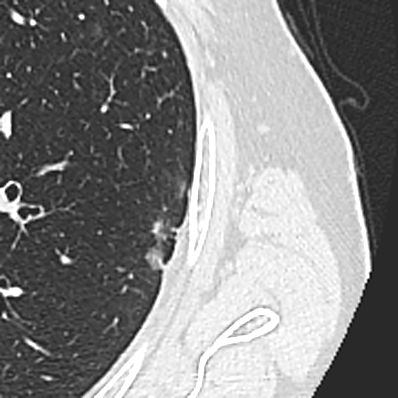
CT of the lungs, series of six enlarged axial images, cranial to caudal, lung window.
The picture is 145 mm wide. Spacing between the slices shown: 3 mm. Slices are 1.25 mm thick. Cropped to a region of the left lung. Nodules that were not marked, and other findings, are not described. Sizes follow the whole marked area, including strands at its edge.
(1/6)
This slice shows a lung nodule of about 19 by 8 mm in the left lung.
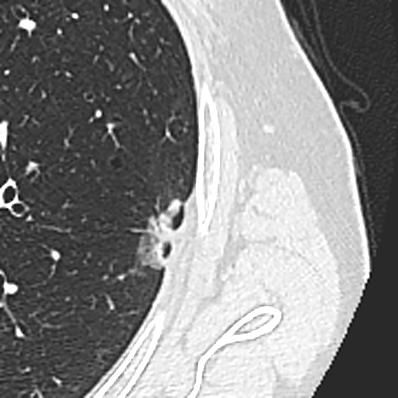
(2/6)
The lung nodule measures about 28 by 12 mm here.
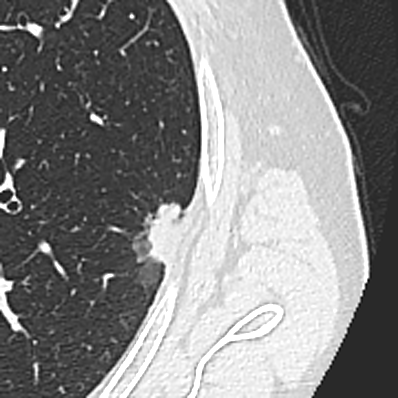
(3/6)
At this level it is about 25 by 16 mm.
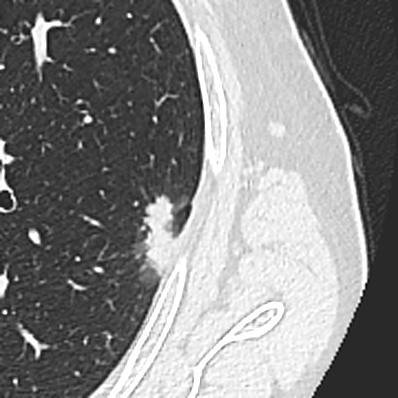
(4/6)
About 29 by 13 mm here.
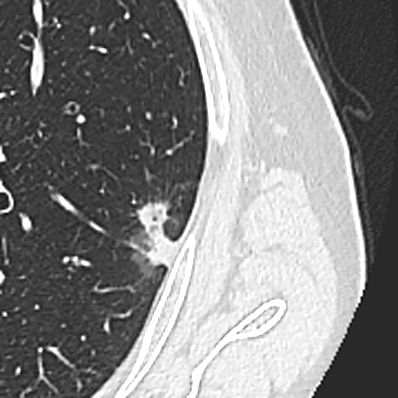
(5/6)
The lung nodule measures about 24 by 16 mm here.
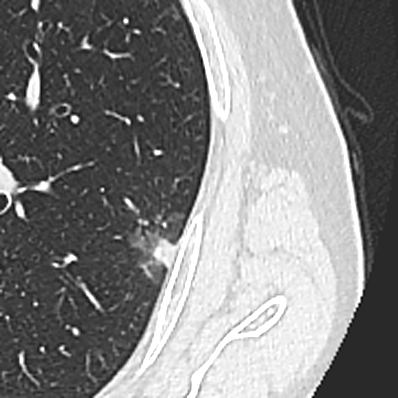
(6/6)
At this level it is about 16 by 12 mm.
IMPRESSION: Lung nodule in the left lung, up to 29 mm on these images.